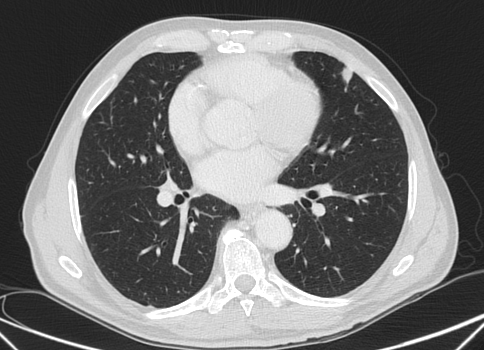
Thoracic CT with intravenous contrast, axial image through the mid lungs, lung window (level -450, width 1500 HU).
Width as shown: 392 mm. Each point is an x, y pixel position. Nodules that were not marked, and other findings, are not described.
Findings: Solid lung nodule in the left mid zone, anteriorly, about 1.4 x 0.8 cm. Location on the image: (347, 74).